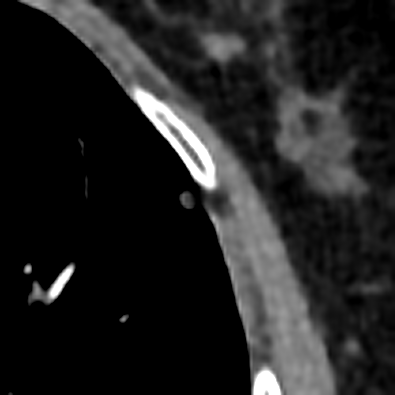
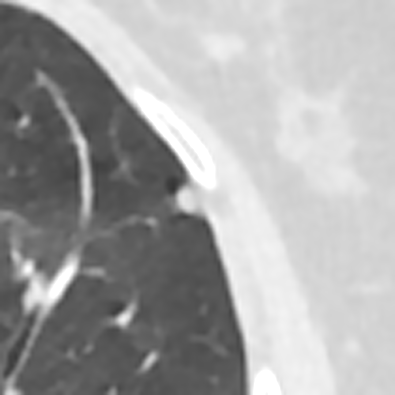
CT of the lungs, axial slice, magnified, shown in a soft-tissue window and a lung window.
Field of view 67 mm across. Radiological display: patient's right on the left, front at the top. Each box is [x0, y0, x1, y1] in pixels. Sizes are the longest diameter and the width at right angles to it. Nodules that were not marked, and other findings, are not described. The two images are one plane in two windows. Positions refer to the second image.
- Findings: This slice shows a nodule of about 6 x 4 mm in the lung, abutting the pleura.
- Position: [177, 184, 202, 213].
- Impression: 6 mm nodule in the lung.